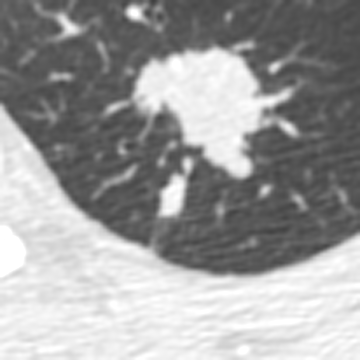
CT of the chest, enlarged axial image, lung window settings.
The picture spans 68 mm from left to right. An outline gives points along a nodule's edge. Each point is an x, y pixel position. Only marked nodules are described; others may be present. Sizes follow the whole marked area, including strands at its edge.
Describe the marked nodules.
There are two pulmonary nodules on this slice. (1) Solid nodule, 7 by 4 mm, peripheral, outline 178,178 164,191 163,212 172,212 181,203 184,183. (2) Solid nodule, 27 by 19 mm, surrounded by aerated lung, outline 146,68 145,103 155,110 166,101 190,142 243,173 240,135 277,99 254,98 240,60 215,50.